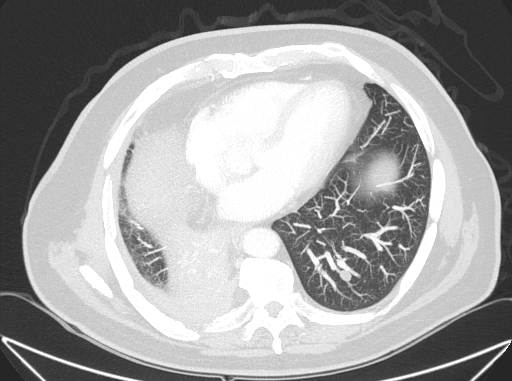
CT of the chest, contrast-enhanced, 12 mm axial MIP, lung window (level -500, width 1500 HU).
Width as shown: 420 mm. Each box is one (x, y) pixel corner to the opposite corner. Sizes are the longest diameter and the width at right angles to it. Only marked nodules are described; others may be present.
Findings: This projection shows a solid nodule of about 1.1 x 1.0 cm in the left lower lobe, posteriorly. Position: (340, 270) to (351, 282).
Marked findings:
Left lower lobe: solid nodule, 1.1 cm.